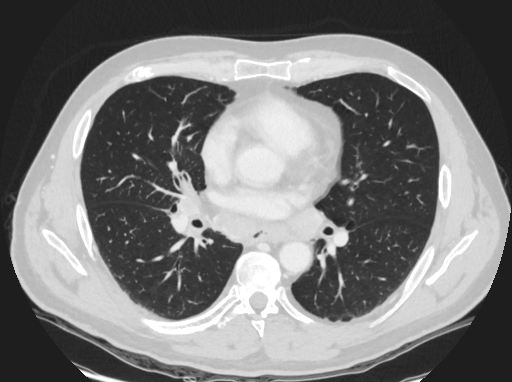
Thoracic CT, contrast-enhanced, an overview slice, then enlarged views.
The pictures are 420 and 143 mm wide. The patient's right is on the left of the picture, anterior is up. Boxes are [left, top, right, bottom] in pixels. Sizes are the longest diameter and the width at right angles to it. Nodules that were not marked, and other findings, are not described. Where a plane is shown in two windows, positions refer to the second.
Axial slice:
Solid mass in the right mid zone, against the mediastinum or hilum, about 30 by 18 mm. It lies within [178, 183, 199, 217].
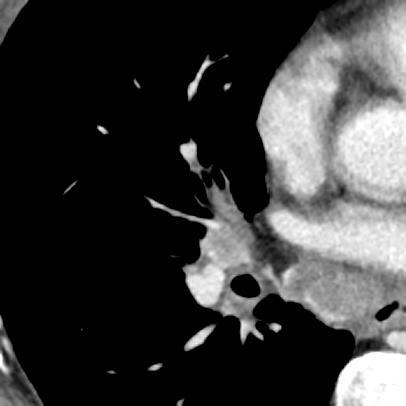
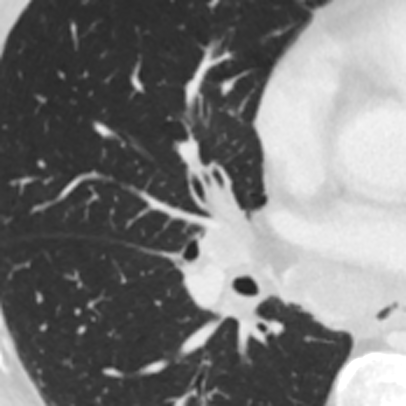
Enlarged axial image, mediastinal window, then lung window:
This slice shows a solid mass of about 30 by 18 mm in the right mid lung, abutting the mediastinal or hilar structures. On the soft-tissue window it remains visible, about 100 HU. Position: [201, 191, 251, 272].
Summary: Solid mass in the mid zone of the right lung, up to 30 mm on these images.